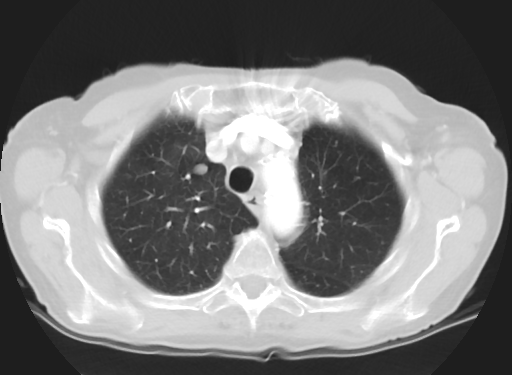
CT of the chest with intravenous contrast, series of six axial images, cranial to caudal, lung window (level -450, width 1500 HU).
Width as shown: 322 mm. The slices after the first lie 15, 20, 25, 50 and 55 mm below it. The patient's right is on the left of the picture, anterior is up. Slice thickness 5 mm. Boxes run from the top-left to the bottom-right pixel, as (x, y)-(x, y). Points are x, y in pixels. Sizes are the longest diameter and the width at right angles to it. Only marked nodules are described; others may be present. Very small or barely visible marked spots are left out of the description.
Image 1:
A nodule is seen in the right upper zone; it measures about 10 by 8 mm on this slice. Location on the image: (193, 164)-(208, 175).
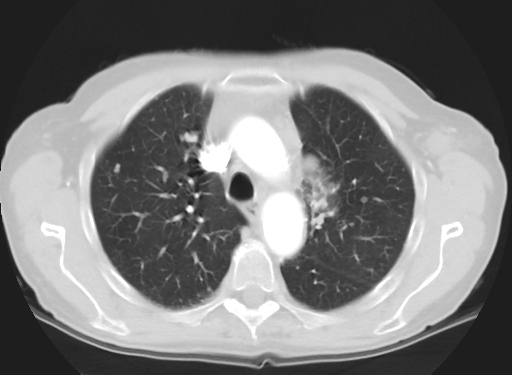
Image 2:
This slice shows four pulmonary lesions. (1) 6 by 3 mm nodule in the upper zone of the right lung, at (116, 168). (2) Nodule, 12 by 8 mm, in the right upper lung, anteriorly, within (179, 132)-(198, 142). (3) Solid lung mass, 47 by 25 mm, in the left upper lobe, within (300, 155)-(340, 229). (4) Nodule, 4 mm, in the upper zone of the left lung, away from the chest wall, within (360, 196)-(366, 202).
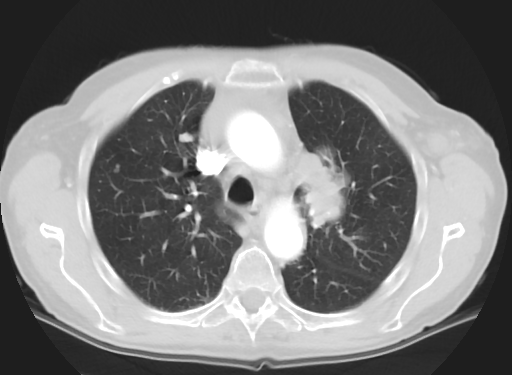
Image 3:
There are three pulmonary lesions on this slice. (1) Nodule, 5 mm, in the upper zone of the right lung, within (114, 165)-(120, 172). (2) Nodule, 12 by 8 mm, in the upper zone of the right lung, anterior, within (177, 132)-(195, 143). (3) 51 by 34 mm solid lung mass in the left upper lobe, abutting the mediastinal or hilar structures, within (295, 150)-(349, 230).
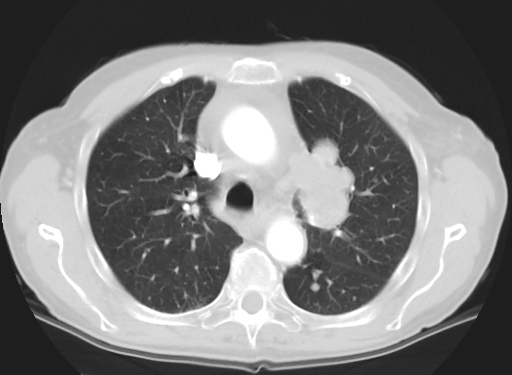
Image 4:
There are two pulmonary lesions on this slice. (1) Nodule, 7 mm, in the upper zone of the left lung, posterior, within (310, 282)-(320, 292). (2) 56 by 42 mm solid lung mass in the left upper lobe, abutting the mediastinal or hilar structures, within (286, 141)-(353, 230).
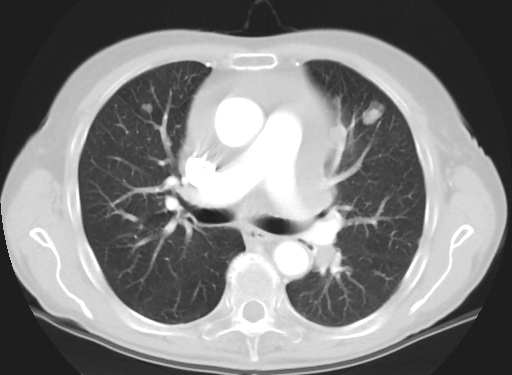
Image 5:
This slice shows at least two nodules. (1) Solid nodule, 19 by 13 mm, in the left lung, posteriorly, within (314, 245)-(336, 270). (2) 16 by 11 mm solid nodule in the left lung, anteriorly, peripheral, within (362, 101)-(384, 125).
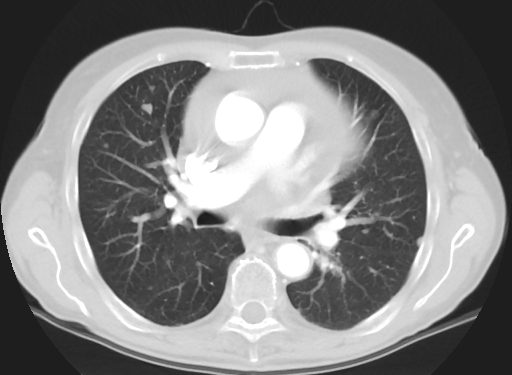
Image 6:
This slice shows four pulmonary nodules. (1) 4 mm nodule in the right mid lung, within (103, 143)-(109, 148). (2) Nodule, 9 by 6 mm, in the right mid lung, anterior, away from the chest wall, within (141, 104)-(152, 114). (3) Nodule, 4 mm, in the left mid zone, surrounded by aerated lung, at (365, 231). (4) Nodule, 8 by 4 mm, in the left mid zone, abutting the pleura, within (416, 236)-(423, 247).
IMPRESSION: These slices show multiple lesions in both lungs.